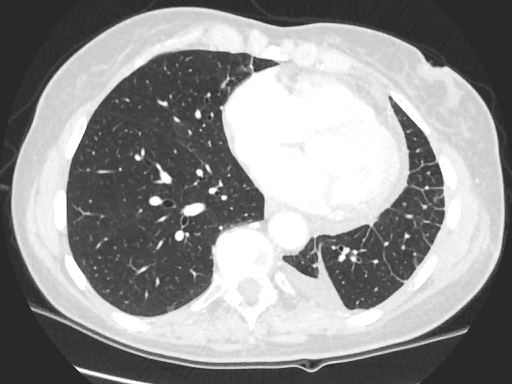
CT of the lungs with intravenous contrast, axial image, lung window.
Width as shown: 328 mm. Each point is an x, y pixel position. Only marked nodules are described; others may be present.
On this image: There is a pulmonary nodule in the left lower zone, measuring about 3 mm. It lies at (404, 204).
Conclusion: Pulmonary nodule in the left lower lung, 3 mm in average diameter.